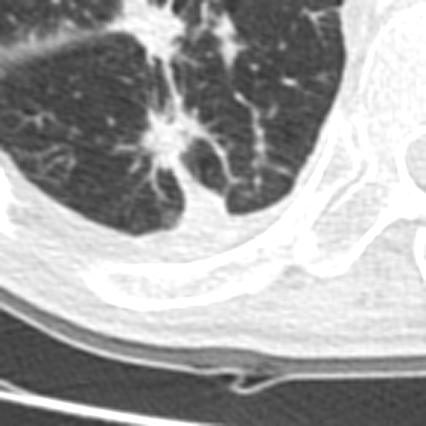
Chest CT, series of three enlarged axial images, cranial to caudal, lung window (level -600, width 1500 HU).
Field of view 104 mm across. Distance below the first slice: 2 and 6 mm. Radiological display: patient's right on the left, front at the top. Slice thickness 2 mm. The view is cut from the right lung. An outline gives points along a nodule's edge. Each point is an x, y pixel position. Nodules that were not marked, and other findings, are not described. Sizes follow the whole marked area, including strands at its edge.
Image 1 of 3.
A solid nodule is seen in the right lung; it measures about 1.5 x 1.3 cm on this slice. Its edge follows (171, 114) (164, 122) (150, 116) (152, 126) (140, 138) (152, 150) (155, 161) (164, 165) (165, 172) (172, 169) (176, 153) (187, 148) (185, 132) (191, 127) (187, 119) (174, 124).
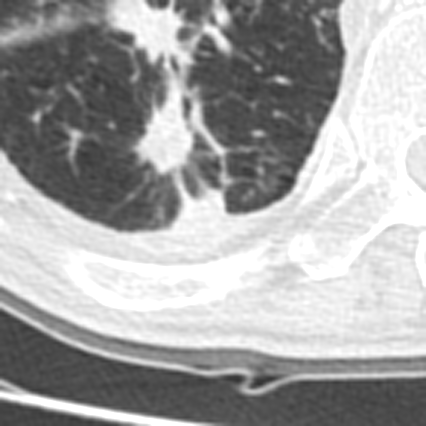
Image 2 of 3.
About 2.4 x 1.3 cm here. It is of uniform soft-tissue density and hides the vessels within it. Outline: (177, 77) (170, 99) (161, 111) (156, 108) (152, 122) (146, 126) (146, 138) (140, 147) (140, 156) (147, 162) (160, 161) (162, 172) (184, 166) (191, 149).
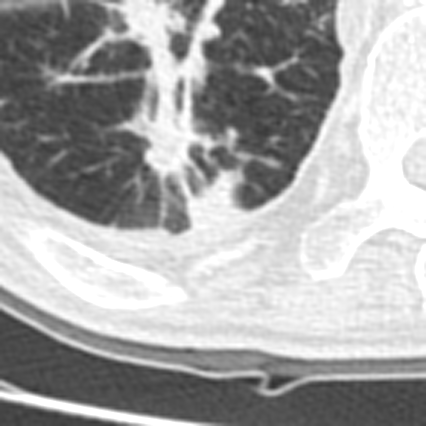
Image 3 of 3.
At this level it is about 2.2 x 2.0 cm. Outline: (190, 87) (181, 127) (176, 126) (167, 99) (151, 120) (141, 116) (119, 126) (149, 138) (147, 166) (162, 172) (190, 166) (191, 144) (202, 135) (194, 129).
Summary: Solid nodule in the right lung, up to 2.4 cm on these images.